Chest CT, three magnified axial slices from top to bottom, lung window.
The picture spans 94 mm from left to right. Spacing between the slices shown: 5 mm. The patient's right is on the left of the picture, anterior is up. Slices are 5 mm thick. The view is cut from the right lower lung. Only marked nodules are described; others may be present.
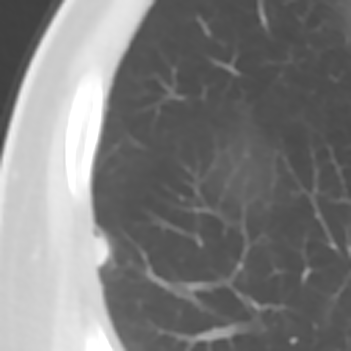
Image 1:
Lesion in the right lower lung, about 1.1 x 0.4 cm.
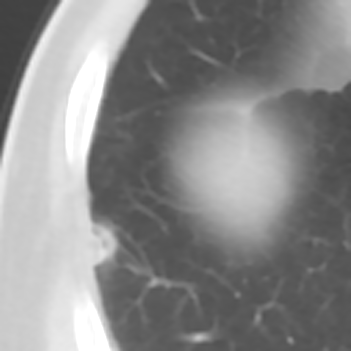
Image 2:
There is a lesion in the right lower lung, measuring about 1.2 x 0.7 cm.
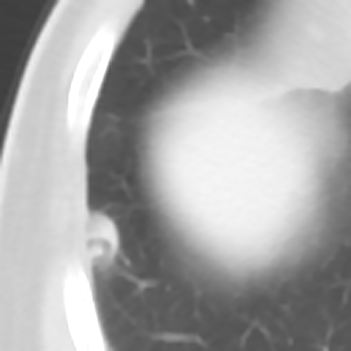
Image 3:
This slice shows a lesion of about 1.7 x 0.8 cm in the right lower zone, against the costal pleura.
Impression: Lesion in the lower zone of the right lung, up to 1.7 cm on these images.